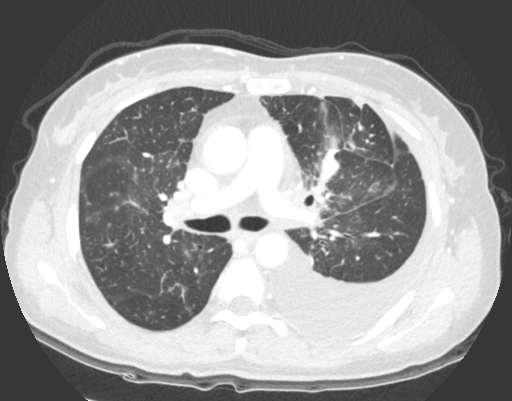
CT of the chest, contrast-enhanced, series of three axial images, cranial to caudal, lung window (level -600, width 1500 HU).
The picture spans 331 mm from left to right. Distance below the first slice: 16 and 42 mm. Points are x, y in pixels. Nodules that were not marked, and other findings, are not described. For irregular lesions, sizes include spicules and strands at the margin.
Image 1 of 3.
A solid mass is seen in the left lung; it measures about 37 x 13 mm on this slice. Location on the image: (329, 168).
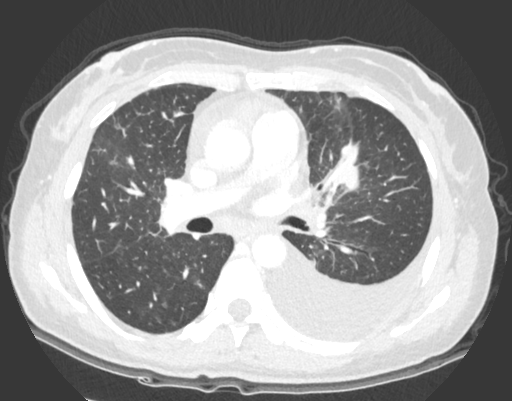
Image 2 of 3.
It measures about 37 x 23 mm on this slice. It lies at (346, 173).
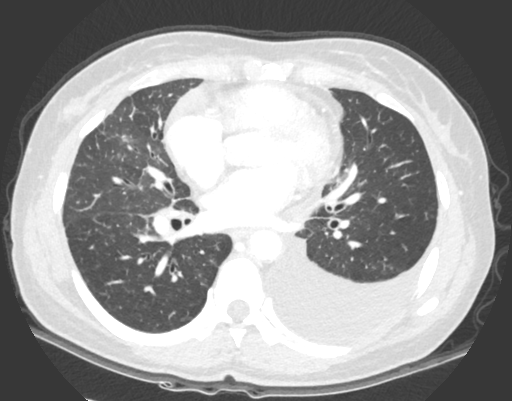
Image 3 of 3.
No nodule is recorded at this level.
IMPRESSION: Solid mass in the left lung, up to 37 mm on these images.